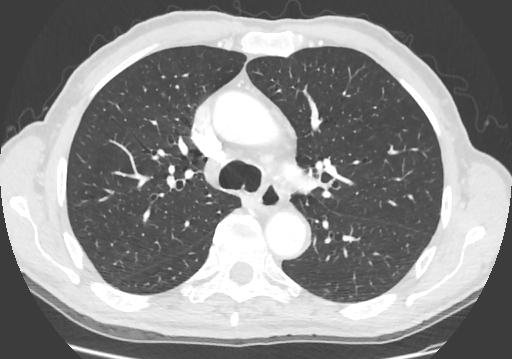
Thoracic CT, four axial slices from top to bottom, lung window.
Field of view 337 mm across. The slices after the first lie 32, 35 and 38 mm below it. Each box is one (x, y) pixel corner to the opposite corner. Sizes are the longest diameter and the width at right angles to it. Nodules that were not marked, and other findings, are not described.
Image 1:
No nodule is recorded at this level.
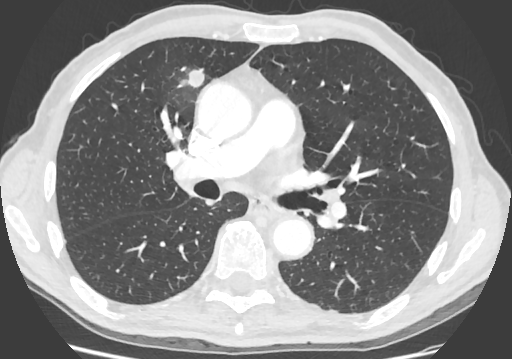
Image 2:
A solid nodule is seen in the right mid lung, anteriorly; it measures about 19 x 12 mm on this slice. Its bounding box is (180, 69) to (205, 88).
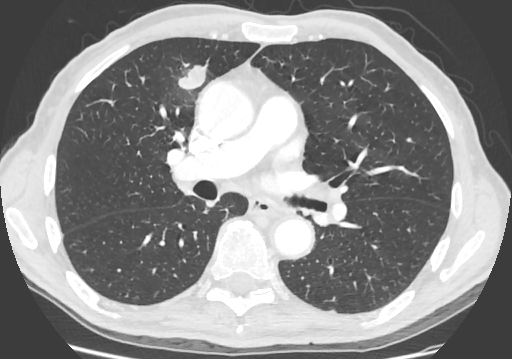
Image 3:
The nodule measures about 24 x 14 mm here. It is of uniform soft-tissue density and hides the vessels within it. It lies within (179, 64) to (209, 90).
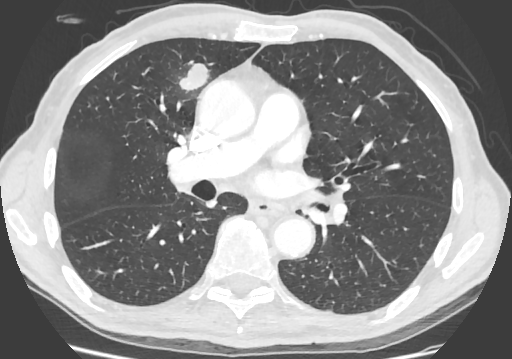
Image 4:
At this level it is about 22 x 14 mm. Position: (180, 63) to (208, 90).
Conclusion: Solid nodule in the right mid lung, up to 24 mm on these images.